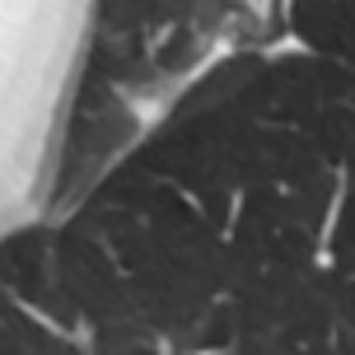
Thoracic CT, enlarged transverse slice, lung window (level -450, width 1500 HU).
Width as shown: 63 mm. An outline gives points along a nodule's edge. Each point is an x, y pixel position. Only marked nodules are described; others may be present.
{"findings": "A solid nodule is seen in the lung, away from the chest wall; it measures about 8 mm on this slice.", "position": "Its outline runs through 132,99 131,113 141,128 161,129 171,104 159,98."}